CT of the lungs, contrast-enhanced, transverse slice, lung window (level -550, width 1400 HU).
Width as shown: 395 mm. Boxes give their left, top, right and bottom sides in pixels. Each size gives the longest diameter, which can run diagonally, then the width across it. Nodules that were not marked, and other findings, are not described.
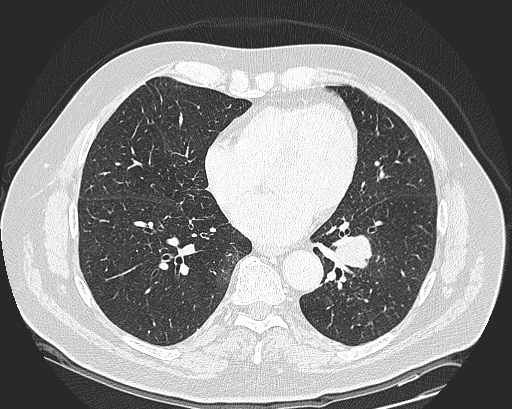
- Findings: There is a solid mass in the left lung, measuring about 27 by 25 mm.
- Position: It lies within left=336, top=237, right=369, bottom=267.